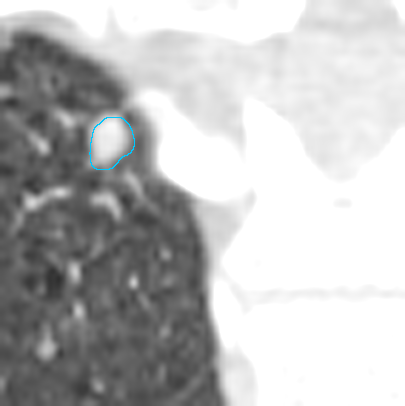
CT of the chest, enlarged coronal reformatted image, lung window settings.
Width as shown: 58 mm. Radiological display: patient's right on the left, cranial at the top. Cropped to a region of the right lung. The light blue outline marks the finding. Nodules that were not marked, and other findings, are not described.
Description: There is a solid lung nodule in the right lung, measuring about 8 x 6 mm. It is of uniform soft-tissue density and hides the vessels within it.
Impression: Right lung: solid lung nodule, 7 mm in average diameter.